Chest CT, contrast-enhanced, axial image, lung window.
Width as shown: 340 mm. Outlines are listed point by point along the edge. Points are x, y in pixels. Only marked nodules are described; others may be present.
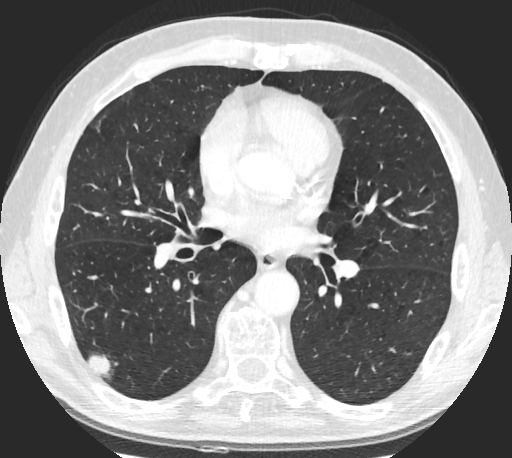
Findings: This slice shows a solid nodule of about 1.6 x 1.4 cm in the right lung, posterior, in contact with the chest wall pleura. It is of uniform soft-tissue density and hides the vessels within it. Its edge follows (88, 361) (89, 366) (99, 375) (108, 371) (110, 368) (109, 361) (106, 359) (105, 356) (92, 356).
Impression: 1.6 cm solid nodule in the right lung.